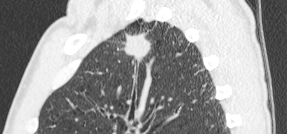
Thoracic CT, sagittal reconstruction, lung window (level -600, width 1500 HU).
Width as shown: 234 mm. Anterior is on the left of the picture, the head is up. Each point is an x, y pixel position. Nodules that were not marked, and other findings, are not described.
There is a solid nodule in the lung, measuring about 23 x 22 mm. It lies at (139, 46).